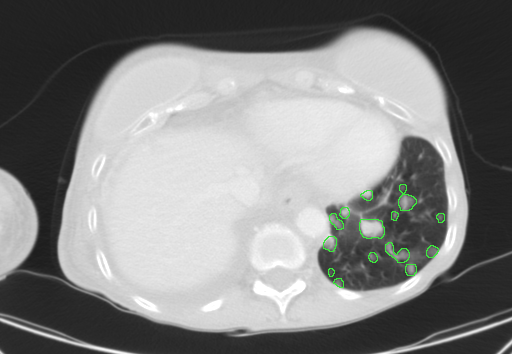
CT of the lungs with intravenous contrast, transverse slice, lung window.
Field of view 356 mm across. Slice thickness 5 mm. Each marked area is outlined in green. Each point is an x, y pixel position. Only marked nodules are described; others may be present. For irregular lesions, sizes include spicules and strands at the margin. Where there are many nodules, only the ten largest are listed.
On this image: This slice shows many nodules. (1) 10 by 9 mm nodule in the left lower zone, against the costal pleura, at (330, 243). (2) 12 by 6 mm nodule in the left lower lung, at (338, 224). (3) 7 mm nodule in the left lower zone, at (344, 212). (4) Nodule, 7 mm, in the left lower zone, at (367, 195). (5) 18 by 15 mm solid nodule in the left lower lobe, surrounded by aerated lung, at (369, 228). (6) Nodule, 6 mm, in the left lower zone, posterior, at (372, 256). (7) 18 by 10 mm cluster of touching nodules or irregular nodule in the left lower lobe, posterior, at (403, 255). (8) Nodule, 12 by 11 mm, in the left lower zone, away from the chest wall, at (406, 202). (9) Nodule, 8 mm, in the left lower lobe, posteriorly, at (410, 269). (10) Nodule, 8 mm, in the left lower lobe, posterior, at (432, 251).
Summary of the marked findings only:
Multiple pulmonary nodules in the left lung, up to 18 mm here.